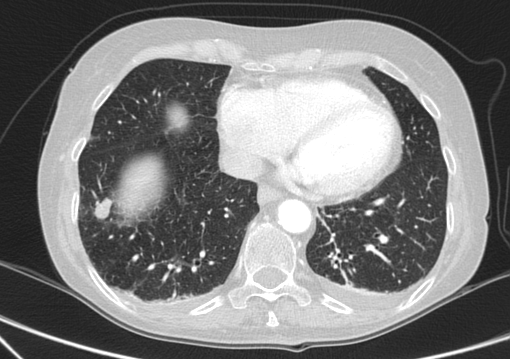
CT of the chest, contrast-enhanced, an overview slice, then enlarged views.
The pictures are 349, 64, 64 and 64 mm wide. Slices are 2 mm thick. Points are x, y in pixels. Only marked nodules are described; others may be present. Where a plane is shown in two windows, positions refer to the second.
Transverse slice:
There is a solid lung nodule in the right lower lobe, measuring about 14 x 10 mm. Location on the image: (102, 211).
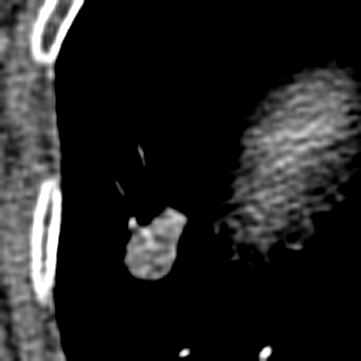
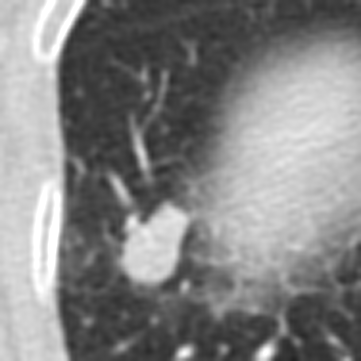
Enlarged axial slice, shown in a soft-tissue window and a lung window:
Solid lung nodule in the right lower lobe, about 14 x 10 mm.
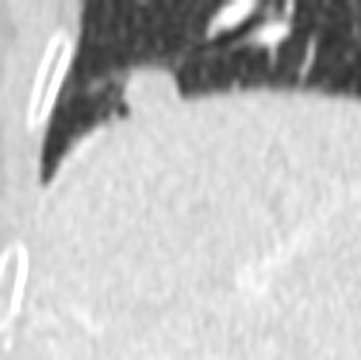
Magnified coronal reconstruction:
This plane shows a solid lung nodule of about 10 x 8 mm in the right lower lobe. It lies at (146, 94).
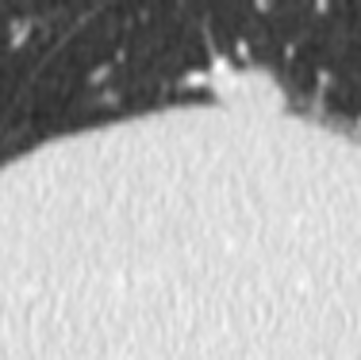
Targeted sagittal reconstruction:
A solid lung nodule is seen in the right lower lobe; it measures about 12 x 8 mm on this plane.
IMPRESSION: Solid lung nodule in the right lower lobe. It is 14 x 10 mm at its widest and spans 8 mm craniocaudally.